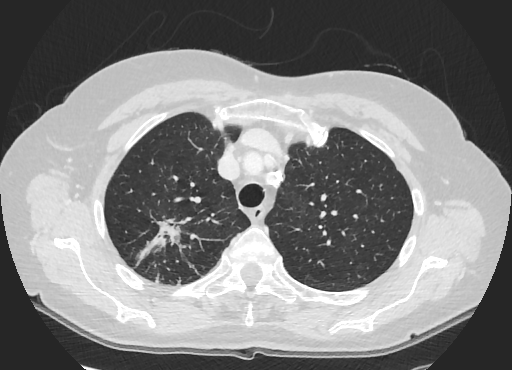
CT of the chest, contrast-enhanced, transverse slice, lung window settings.
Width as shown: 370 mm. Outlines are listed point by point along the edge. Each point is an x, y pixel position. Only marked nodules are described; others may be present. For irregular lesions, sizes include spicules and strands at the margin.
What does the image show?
There is a solid lung mass in the right upper zone, measuring about 4.0 x 2.6 cm.
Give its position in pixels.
Its outline runs through 173,218 152,222 159,229 142,248 139,261 152,255 155,249 166,248 170,240 175,243 183,240 183,234 177,229 179,224 174,223.